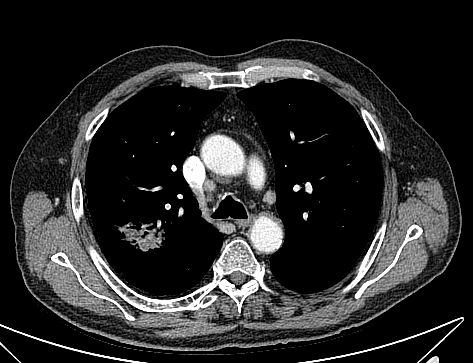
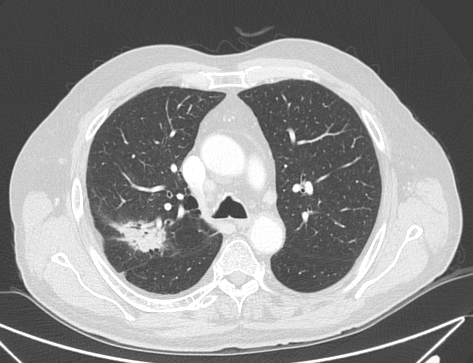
Chest CT, contrast-enhanced, transverse slice, mediastinal window, then lung window.
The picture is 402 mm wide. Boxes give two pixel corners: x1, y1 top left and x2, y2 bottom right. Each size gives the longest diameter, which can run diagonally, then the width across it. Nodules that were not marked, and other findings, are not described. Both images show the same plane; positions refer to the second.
- Findings: Mass in the right lung, posteriorly, about 49 by 32 mm.
- Position: It lies within x1=110 y1=217 x2=165 y2=252.
- Impression: Mass in the right lung, 49 mm.